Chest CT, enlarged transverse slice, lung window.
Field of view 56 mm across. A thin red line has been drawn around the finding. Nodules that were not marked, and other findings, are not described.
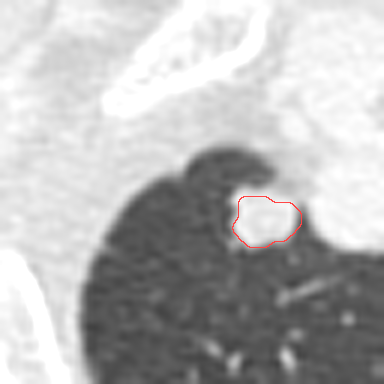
An ovoid solid nodule is seen in the lung, abutting the mediastinal or hilar structures; it measures about 10 by 7 mm on this slice.